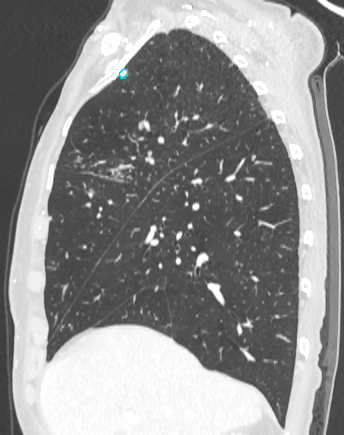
CT of the lungs with intravenous contrast, sagittal reformat, lung window (level -600, width 1600 HU).
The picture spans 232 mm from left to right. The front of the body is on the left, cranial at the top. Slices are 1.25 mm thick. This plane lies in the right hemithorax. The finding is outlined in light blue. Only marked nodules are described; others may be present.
Findings: There is a pulmonary nodule in the right lung, anteriorly, measuring about 6 x 4 mm.
IMPRESSION: 6 mm pulmonary nodule in the right lung.